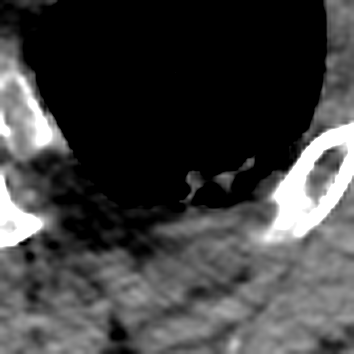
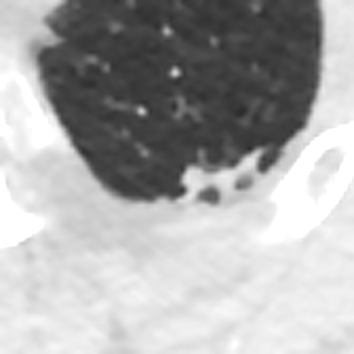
Thoracic CT, magnified transverse slice, shown in a soft-tissue window and a lung window.
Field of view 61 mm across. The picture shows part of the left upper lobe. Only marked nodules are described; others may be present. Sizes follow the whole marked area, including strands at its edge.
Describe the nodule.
Irregular nodule or cluster of touching nodules in the left upper lobe, against the costal pleura, about 15 x 8 mm.